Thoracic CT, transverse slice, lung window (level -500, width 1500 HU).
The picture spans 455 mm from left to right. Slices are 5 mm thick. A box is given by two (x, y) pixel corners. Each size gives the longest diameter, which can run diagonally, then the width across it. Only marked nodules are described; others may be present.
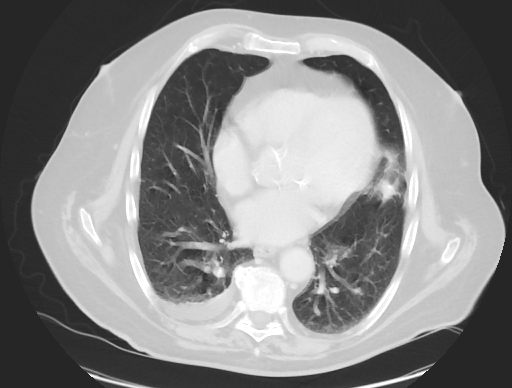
A solid mass is seen in the left lower zone; it measures about 50 by 28 mm on this slice. Location on the image: (370, 149)-(403, 204).